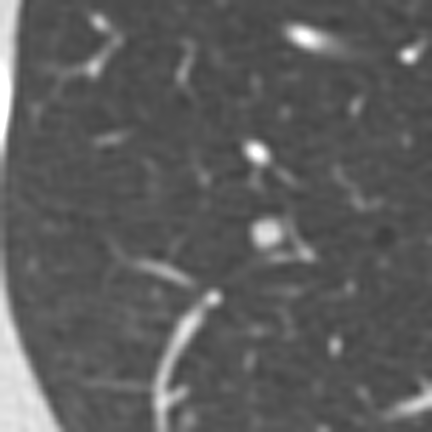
CT of the lungs, magnified axial slice, lung window (level -600, width 1600 HU).
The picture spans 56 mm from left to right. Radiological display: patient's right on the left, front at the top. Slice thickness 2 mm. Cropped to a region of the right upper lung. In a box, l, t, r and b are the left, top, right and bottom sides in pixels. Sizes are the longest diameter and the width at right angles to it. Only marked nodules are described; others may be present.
On this image: Pulmonary nodule in the right upper zone, away from the chest wall, about 0.5 x 0.4 cm. Location on the image: l=256, t=216, r=289, b=254.